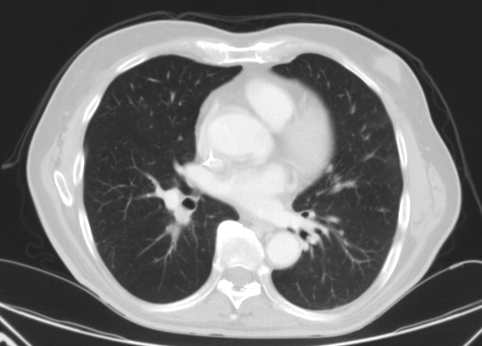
Chest CT with intravenous contrast, transverse slice, lung window (level -450, width 1500 HU).
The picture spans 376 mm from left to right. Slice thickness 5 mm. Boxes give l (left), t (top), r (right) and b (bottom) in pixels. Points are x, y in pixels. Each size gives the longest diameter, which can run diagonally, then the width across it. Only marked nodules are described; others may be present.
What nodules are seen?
There are four pulmonary nodules on this slice. (1) Nodule, 0.3 x 0.3 cm, in the right mid lung, surrounded by aerated lung, at (179, 138). (2) Solid nodule, 1.5 x 1.1 cm, in the right mid lung, within l=175, t=209, r=189, b=226. (3) 0.8 x 0.5 cm nodule in the left lung, within l=325, t=165, r=333, b=172. (4) 0.5 x 0.4 cm nodule in the left lung, away from the chest wall, within l=338, t=230, r=344, b=235.